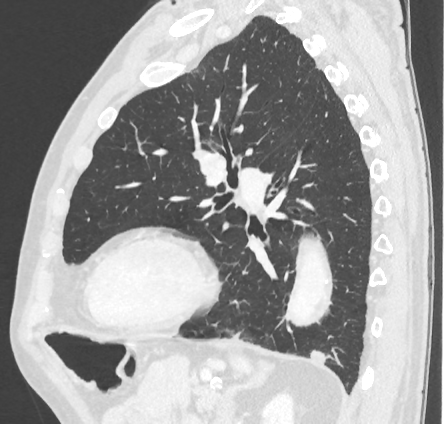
CT of the chest with intravenous contrast, sagittal reconstruction, lung window (level -600, width 1600 HU).
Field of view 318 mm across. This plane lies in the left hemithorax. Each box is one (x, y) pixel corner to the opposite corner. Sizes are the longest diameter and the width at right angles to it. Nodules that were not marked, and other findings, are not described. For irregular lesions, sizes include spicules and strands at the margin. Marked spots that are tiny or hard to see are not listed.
This plane shows a cluster of touching nodules or irregular nodule of about 1.6 x 0.9 cm in the left lower lobe, posterior. Location on the image: (310, 350) to (331, 362).